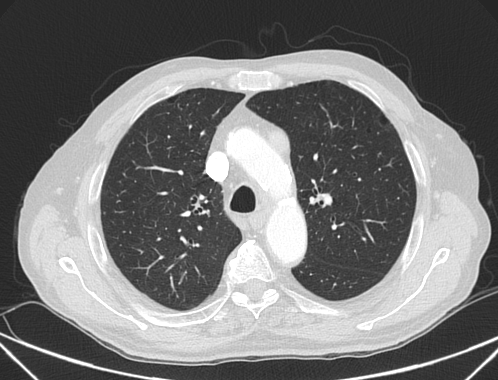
CT of the chest, transverse slice through the upper lungs, lung window settings.
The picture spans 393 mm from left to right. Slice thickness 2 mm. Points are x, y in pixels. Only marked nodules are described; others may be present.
Nodule in the right upper lobe, peripheral, about 3 mm. Location on the image: (105, 213).